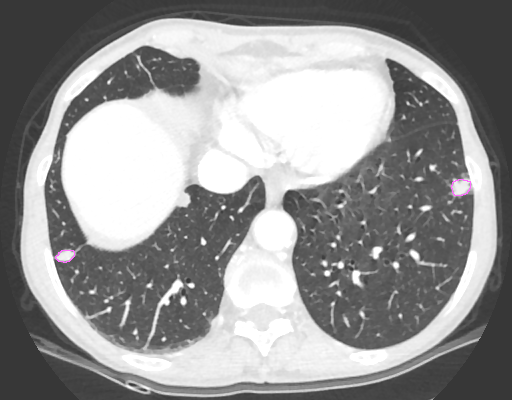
Thoracic CT, axial image, lung window.
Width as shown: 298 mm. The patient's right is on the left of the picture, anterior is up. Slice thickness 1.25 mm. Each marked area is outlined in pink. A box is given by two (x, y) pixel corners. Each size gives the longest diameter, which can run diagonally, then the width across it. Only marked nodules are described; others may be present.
This slice shows two pulmonary nodules. (1) Solid nodule, 11 x 6 mm, in the basal zone of the right lung, in contact with the chest wall pleura, within (56, 251)-(73, 261). (2) Nodule, 11 x 9 mm, in the left lower zone, in contact with the chest wall pleura, within (452, 180)-(469, 194).